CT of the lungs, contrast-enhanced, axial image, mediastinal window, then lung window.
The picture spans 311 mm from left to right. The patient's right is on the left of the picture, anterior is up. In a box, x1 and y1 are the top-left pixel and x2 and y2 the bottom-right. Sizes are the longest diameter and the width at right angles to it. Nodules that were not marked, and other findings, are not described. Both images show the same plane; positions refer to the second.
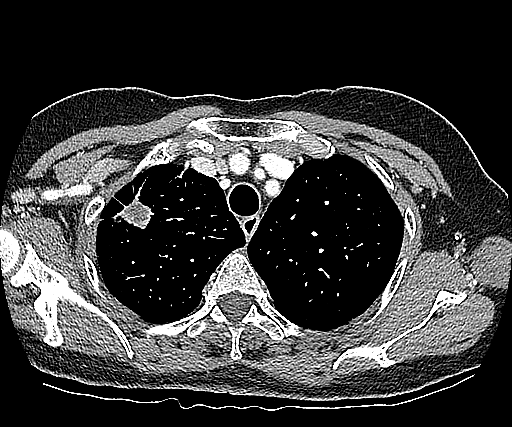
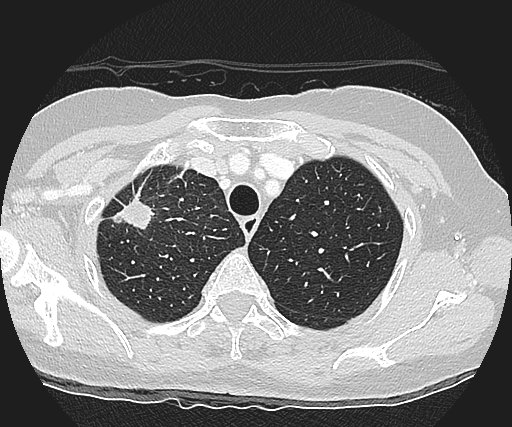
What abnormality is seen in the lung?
There is a solid nodule in the right upper zone, peripheral, measuring about 2.2 x 2.0 cm.
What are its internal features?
It is of uniform soft-tissue density and hides the vessels within it. On the soft-tissue window it remains visible, about 80 HU. It lies about 8 mm from the chest wall pleura.
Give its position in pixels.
It lies within x1=117 y1=198 x2=153 y2=230.